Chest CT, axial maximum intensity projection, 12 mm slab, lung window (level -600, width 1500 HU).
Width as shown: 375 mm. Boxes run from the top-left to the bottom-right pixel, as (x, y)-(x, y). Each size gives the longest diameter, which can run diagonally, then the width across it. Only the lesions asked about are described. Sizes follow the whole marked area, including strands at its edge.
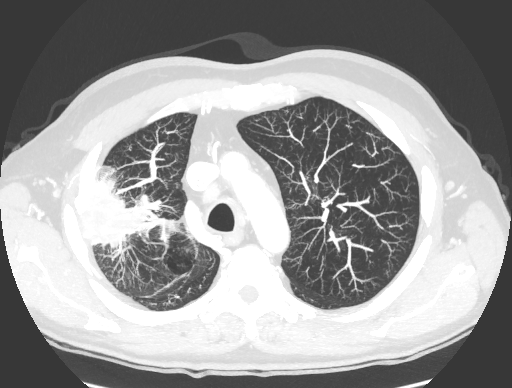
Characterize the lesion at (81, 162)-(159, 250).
Irregularly shaped solid mass in the right upper zone, about 66 x 59 mm.